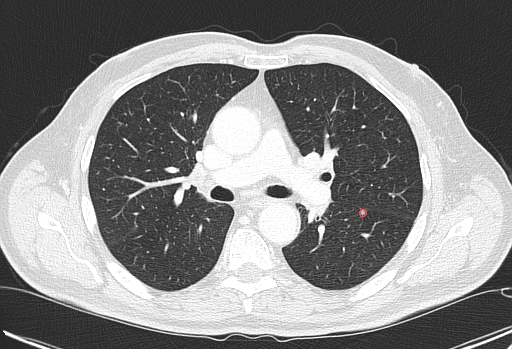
CT of the chest with intravenous contrast, axial slice, lung window settings.
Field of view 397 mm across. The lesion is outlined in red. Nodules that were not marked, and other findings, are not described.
On this image: There is a nodule in the left lung, away from the chest wall, measuring about 4 mm.
Impression: Left lung: nodule, 4 mm.